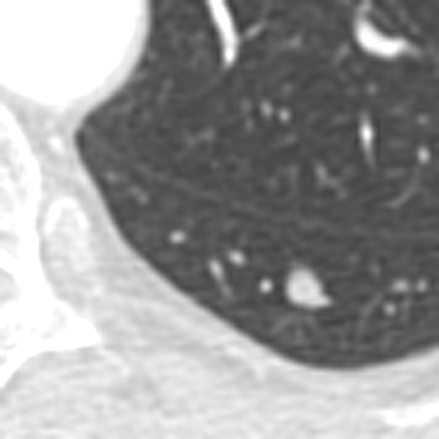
CT of the chest, targeted transverse slice, lung window (level -600, width 1600 HU).
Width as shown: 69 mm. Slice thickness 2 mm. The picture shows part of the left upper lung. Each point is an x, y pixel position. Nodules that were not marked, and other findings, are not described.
{"findings": "A solid nodule is seen in the left upper lung; it measures about 4 mm on this slice.", "position": "It lies at (303, 290)."}